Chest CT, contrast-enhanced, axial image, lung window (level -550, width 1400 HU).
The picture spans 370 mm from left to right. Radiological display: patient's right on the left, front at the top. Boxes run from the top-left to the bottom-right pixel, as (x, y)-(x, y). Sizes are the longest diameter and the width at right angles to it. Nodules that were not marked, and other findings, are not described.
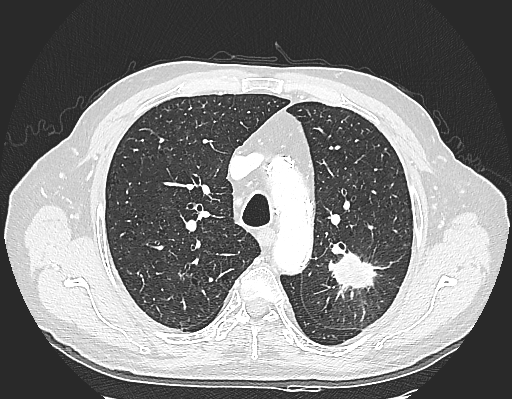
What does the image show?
Lobulated or irregular solid lung mass in the left upper zone, about 37 by 30 mm.
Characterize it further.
It is of uniform soft-tissue density and hides the vessels within it.
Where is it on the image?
It lies within (328, 249)-(377, 293).